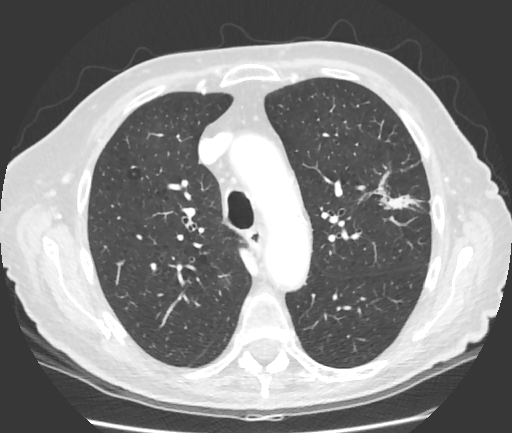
CT of the chest with intravenous contrast, axial image, lung window.
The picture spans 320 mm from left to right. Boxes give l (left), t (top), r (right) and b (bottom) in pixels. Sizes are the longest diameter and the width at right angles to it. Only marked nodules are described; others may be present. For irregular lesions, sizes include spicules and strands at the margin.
- Findings: Solid nodule in the left upper zone, about 1.6 x 0.7 cm.
- Position: Its bounding box is l=388, t=196, r=413, b=207.